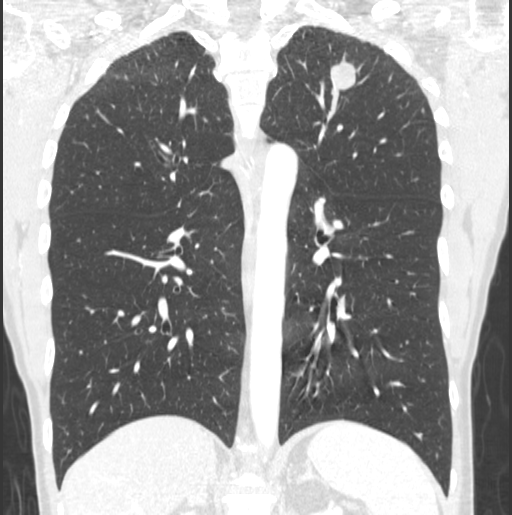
CT of the lungs, coronal reformatted image, lung window.
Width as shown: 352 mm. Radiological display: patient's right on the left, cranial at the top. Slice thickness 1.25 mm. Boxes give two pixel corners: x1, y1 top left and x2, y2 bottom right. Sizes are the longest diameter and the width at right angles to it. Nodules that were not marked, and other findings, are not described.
A round solid nodule is seen in the left upper lobe; it measures about 21 by 20 mm on this plane. It is dense throughout, with no ground-glass part. It lies within x1=330 y1=62 x2=355 y2=88.